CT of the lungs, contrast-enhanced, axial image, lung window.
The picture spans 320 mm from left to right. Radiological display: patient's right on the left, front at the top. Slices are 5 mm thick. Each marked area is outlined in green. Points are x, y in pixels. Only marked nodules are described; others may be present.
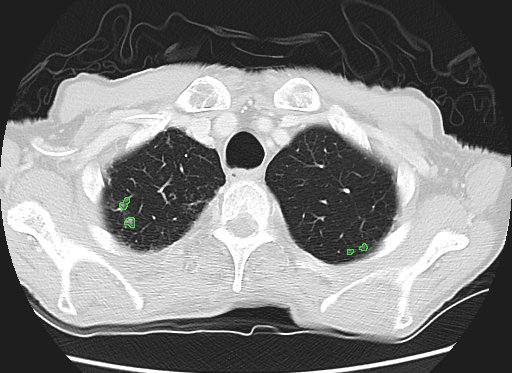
FINDINGS: At least four nodules are seen on this slice. (1) 7 by 4 mm irregular nodule or cluster of touching nodules in the right apical zone, at (123, 205). (2) 5 mm lung nodule in the right apical lung, at (130, 221). (3) 3 mm lung nodule in the left upper zone, posterior, at (349, 251). (4) 4 mm lung nodule in the left upper zone, posterior, close to the pleura, at (364, 247).
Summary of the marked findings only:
Multiple pulmonary nodules in both lungs, up to 7 mm here.